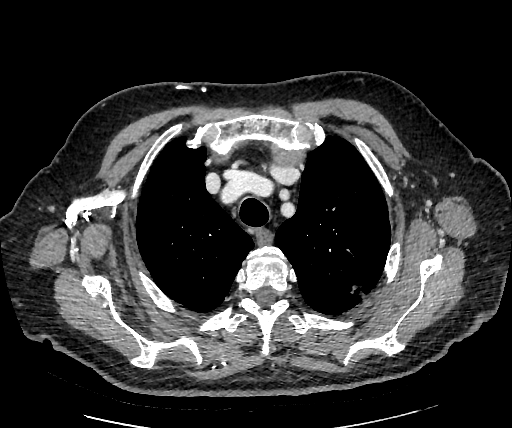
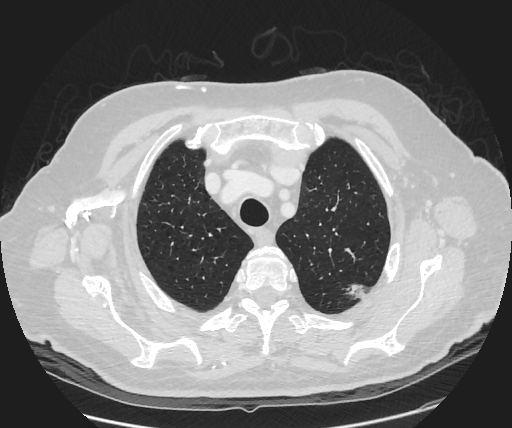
Chest CT with intravenous contrast, axial image, shown in a soft-tissue window and a lung window.
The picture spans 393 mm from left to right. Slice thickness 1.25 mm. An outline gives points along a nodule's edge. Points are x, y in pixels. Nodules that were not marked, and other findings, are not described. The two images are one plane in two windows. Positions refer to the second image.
- Findings: This slice shows a nodule of about 2.1 x 1.3 cm in the left upper lung, posteriorly, against the costal pleura.
- Position: (371, 288) (362, 284) (351, 285) (346, 289) (345, 293) (349, 299) (360, 300) (369, 292).
- Impression: Left upper zone: nodule, 2.1 cm.